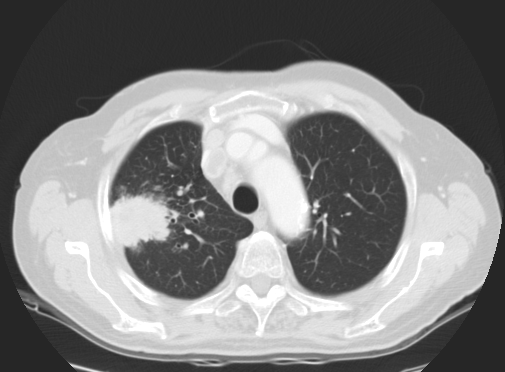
Thoracic CT, transverse slice, lung window settings.
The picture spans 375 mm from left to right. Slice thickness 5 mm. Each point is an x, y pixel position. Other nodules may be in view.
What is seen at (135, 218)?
Solid lung mass in the right upper lobe, against the costal pleura, about 4.8 x 4.1 cm. It is dense throughout, with no ground-glass part.